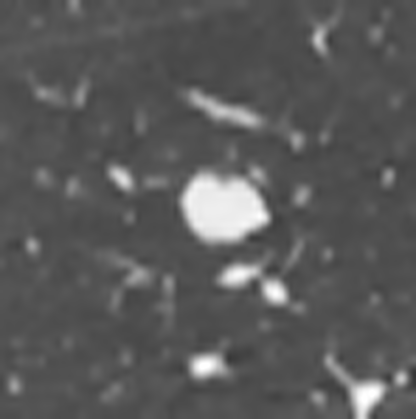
Thoracic CT, magnified coronal reformat, lung window.
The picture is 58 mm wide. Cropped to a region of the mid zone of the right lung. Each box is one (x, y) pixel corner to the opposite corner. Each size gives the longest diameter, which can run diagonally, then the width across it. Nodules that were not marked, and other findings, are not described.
Findings: Solid pulmonary nodule in the mid zone of the right lung, about 12 x 11 mm. It is dense throughout, with no ground-glass part. It lies within (189, 169) to (265, 240).
Conclusion: Solid pulmonary nodule in the mid zone of the right lung, 12 mm.